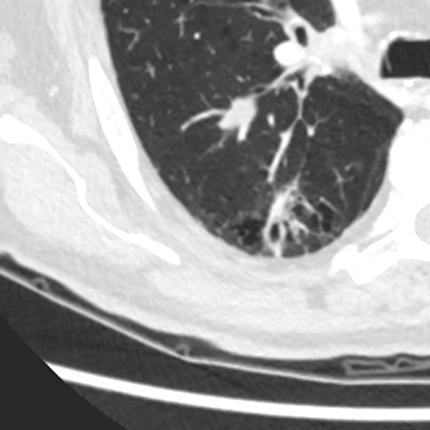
Chest CT, series of four enlarged axial images, cranial to caudal, lung window.
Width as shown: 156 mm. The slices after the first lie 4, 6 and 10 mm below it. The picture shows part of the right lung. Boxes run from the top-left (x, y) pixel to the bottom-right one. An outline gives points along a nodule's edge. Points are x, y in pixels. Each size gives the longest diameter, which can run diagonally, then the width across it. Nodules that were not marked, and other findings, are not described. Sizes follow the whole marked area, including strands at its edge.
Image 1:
This slice shows two pulmonary nodules. (1) Solid nodule, 1.9 x 1.1 cm, in the right lung, within (217, 93) to (259, 131). (2) 1.7 x 0.9 cm solid nodule in the right lung, within (271, 183) to (299, 222).
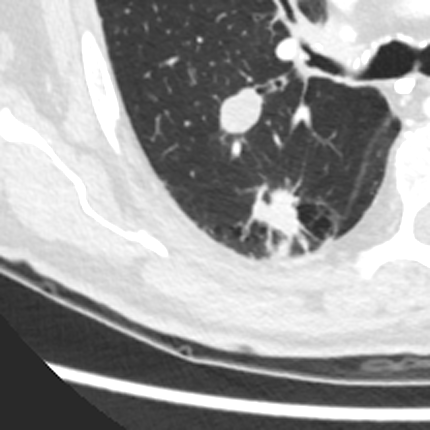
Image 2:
This slice shows at least two nodules. (1) Solid nodule, 1.9 x 1.4 cm, in the right lung, surrounded by aerated lung, within (221, 89) to (264, 135). (2) Cluster of touching nodules or irregular nodule, 2.8 x 2.0 cm, in the right lung, within (252, 186) to (307, 255).
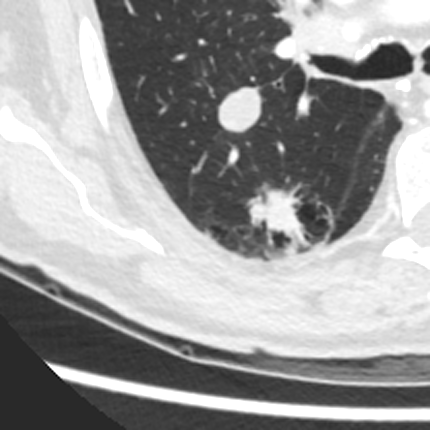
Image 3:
This slice shows at least two nodules. (1) 2.0 x 1.5 cm solid nodule in the right lung, away from the chest wall, within (217, 87) to (264, 135). (2) 2.8 x 1.9 cm cluster of touching nodules or irregular nodule in the right lung, within (246, 184) to (309, 255).
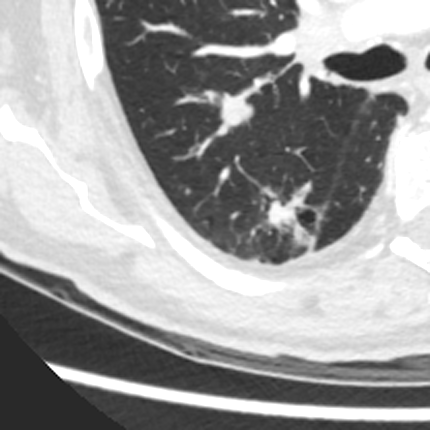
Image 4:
This slice shows at least two nodules. (1) Cluster of touching nodules or irregular nodule, 2.9 x 1.7 cm, in the right lung, away from the chest wall, outline 255,89 238,95 205,91 205,99 189,95 177,104 206,102 218,107 221,125 215,135 226,135 234,125 253,116 246,101 255,94. (2) Irregular nodule or cluster of touching nodules, 2.8 x 2.1 cm, in the right lung, within (261, 182) to (324, 247).
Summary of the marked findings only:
Multiple pulmonary nodules in the right lung.